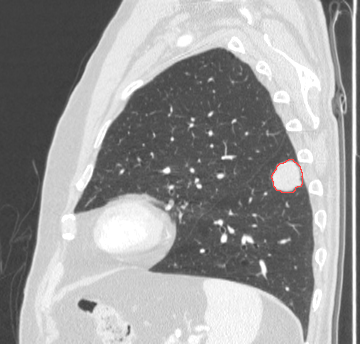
CT of the lungs, sagittal reformat, lung window (level -600, width 1600 HU).
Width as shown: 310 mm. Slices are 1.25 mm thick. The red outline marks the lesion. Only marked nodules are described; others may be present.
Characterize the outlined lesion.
A solid mass is seen in the lung, posterior; it measures about 29 by 26 mm on this plane.
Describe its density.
It is of uniform soft-tissue density and hides the vessels within it.